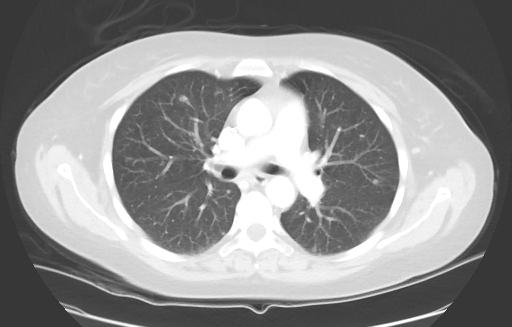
Chest CT with intravenous contrast, series of five axial images, cranial to caudal, lung window.
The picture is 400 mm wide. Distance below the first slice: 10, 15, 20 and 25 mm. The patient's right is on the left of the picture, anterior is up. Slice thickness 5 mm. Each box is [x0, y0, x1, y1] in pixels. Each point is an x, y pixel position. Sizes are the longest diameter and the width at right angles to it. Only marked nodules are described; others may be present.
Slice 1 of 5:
This slice shows six pulmonary nodules. (1) Nodule, 0.7 x 0.6 cm, in the right mid zone, anterior, away from the chest wall, within [180, 96, 188, 103]. (2) 0.4 x 0.3 cm nodule in the right mid zone, posterior, abutting the mediastinal or hilar structures, at (223, 234). (3) 0.5 x 0.4 cm nodule in the right mid zone, at (228, 192). (4) 0.4 x 0.4 cm nodule in the left mid lung, posteriorly, subpleural, at (314, 249). (5) Nodule, 0.3 x 0.2 cm, in the left mid lung, posteriorly, subpleural, at (339, 247). (6) Nodule, 0.5 x 0.5 cm, in the left mid zone, at (375, 181).
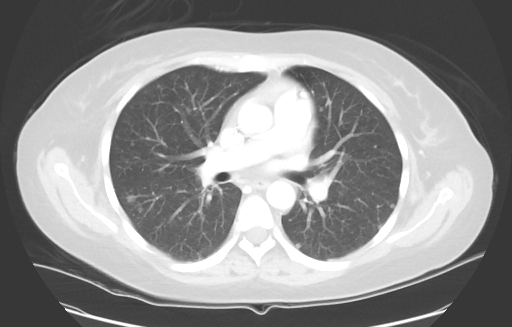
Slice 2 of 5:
This slice shows nine pulmonary nodules. (1) Nodule, 1.0 x 0.6 cm, in the right mid zone, subpleural, within [127, 195, 137, 202]. (2) 0.5 x 0.4 cm nodule in the right lung, posteriorly, at (139, 210). (3) Nodule, 0.5 x 0.3 cm, in the right mid zone, posteriorly, surrounded by aerated lung, at (179, 218). (4) Nodule, 0.5 x 0.4 cm, in the left mid zone, posteriorly, against the mediastinum or hilum, at (299, 245). (5) Nodule, 0.4 x 0.4 cm, in the mid zone of the left lung, anterior, at (321, 109). (6) Nodule, 0.4 x 0.3 cm, in the left mid lung, anterior, surrounded by aerated lung, at (340, 122). (7) Nodule, 0.4 x 0.3 cm, in the left mid lung, at (375, 146). (8) 0.6 x 0.3 cm nodule in the left mid zone, posteriorly, at (380, 227). (9) Nodule, 0.4 x 0.4 cm, in the left mid zone, posterior, against the costal pleura, at (392, 205).
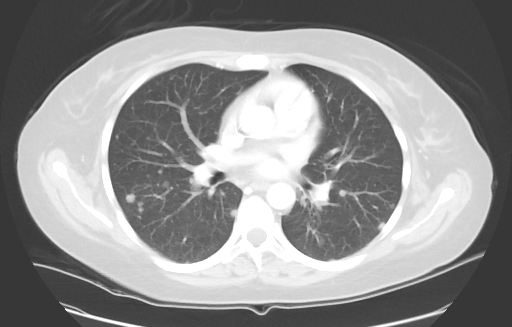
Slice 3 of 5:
There are nine pulmonary nodules on this slice. (1) Nodule, 0.5 x 0.4 cm, in the right lung, subpleural, at (116, 137). (2) 0.9 x 0.7 cm nodule in the right mid zone, subpleural, within [126, 194, 135, 204]. (3) 0.9 x 0.6 cm nodule in the right lung, posterior, within [137, 202, 144, 213]. (4) 0.4 x 0.4 cm nodule in the right lung, away from the chest wall, at (160, 172). (5) Nodule, 0.6 x 0.5 cm, in the right lung, surrounded by aerated lung, within [162, 180, 168, 187]. (6) 0.7 x 0.6 cm nodule in the right lung, posteriorly, within [229, 210, 237, 217]. (7) 0.7 x 0.6 cm nodule in the left mid lung, within [340, 190, 346, 198]. (8) 0.9 x 0.5 cm nodule in the left mid zone, posterior, against the costal pleura, within [377, 223, 386, 231]. (9) 0.6 x 0.3 cm nodule in the left mid lung, posteriorly, against the costal pleura, at (393, 204).
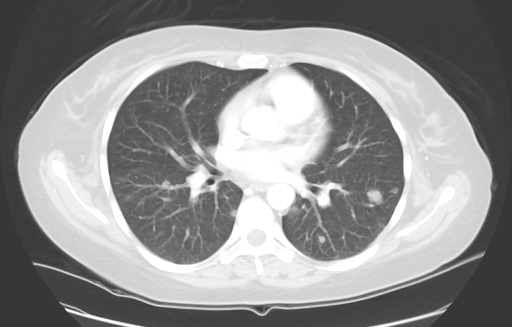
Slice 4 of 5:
Five nodules are seen on this slice. (1) Nodule, 0.7 x 0.6 cm, in the right lung, surrounded by aerated lung, within [162, 181, 170, 188]. (2) 0.6 x 0.5 cm nodule in the right lung, posterior, at (234, 212). (3) 0.7 x 0.6 cm nodule in the left lung, posterior, within [317, 236, 325, 243]. (4) 1.7 x 1.1 cm solid nodule in the left lung, within [367, 190, 384, 205]. (5) Nodule, 0.7 x 0.5 cm, in the left lung, close to the pleura, within [390, 189, 398, 194].
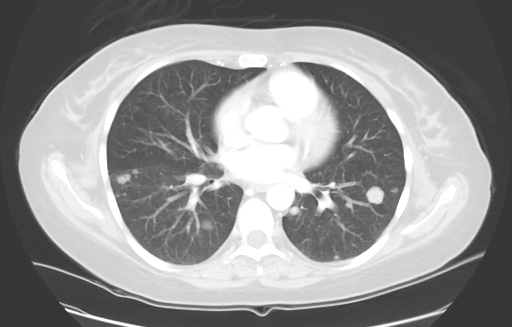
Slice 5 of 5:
Nine nodules are seen on this slice. (1) Nodule, 0.4 x 0.4 cm, in the right lung, against the costal pleura, at (117, 195). (2) Nodule, 1.2 x 0.8 cm, in the right lung, subpleural, within [117, 174, 130, 184]. (3) Nodule, 0.3 x 0.3 cm, in the right lung, subpleural, at (125, 193). (4) 0.6 x 0.6 cm nodule in the right lung, surrounded by aerated lung, within [132, 168, 139, 174]. (5) Nodule, 1.2 x 0.8 cm, posteriorly, away from the chest wall, within [198, 221, 214, 231]. (6) Nodule, 0.9 x 0.8 cm, in the left lung, posteriorly, within [288, 207, 299, 216]. (7) Nodule, 0.5 x 0.4 cm, in the left lung, posteriorly, abutting the pleura, within [333, 255, 339, 259]. (8) 1.6 x 1.5 cm solid nodule in the left lung, within [367, 186, 384, 205]. (9) 0.6 x 0.3 cm nodule in the left lung, within [391, 189, 398, 192].
Impression: These slices show multiple nodules in both lungs.